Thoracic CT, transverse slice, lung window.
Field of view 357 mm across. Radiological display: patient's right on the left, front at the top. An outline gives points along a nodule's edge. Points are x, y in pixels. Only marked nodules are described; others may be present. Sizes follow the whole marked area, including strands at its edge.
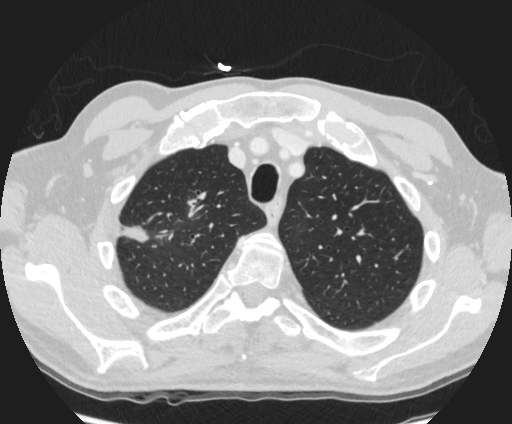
On this image: There is a solid lesion in the right upper lobe, in contact with the chest wall pleura, measuring about 31 by 24 mm. It is dense throughout, with no ground-glass part. Outline: 125,203 116,219 115,245 116,239 121,236 129,236 136,240 146,241 148,239 148,236 141,227 130,226 126,228 121,225 120,212.
Summary: Solid lesion in the right upper lobe, 31 mm.